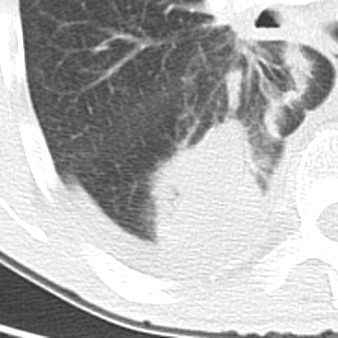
CT of the chest, enlarged transverse slice, lung window (level -600, width 1500 HU).
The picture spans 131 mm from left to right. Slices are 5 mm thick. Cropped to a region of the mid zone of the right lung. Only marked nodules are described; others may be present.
On this image: There is a solid mass in the mid zone of the right lung, measuring about 56 x 42 mm. It is of uniform soft-tissue density and hides the vessels within it.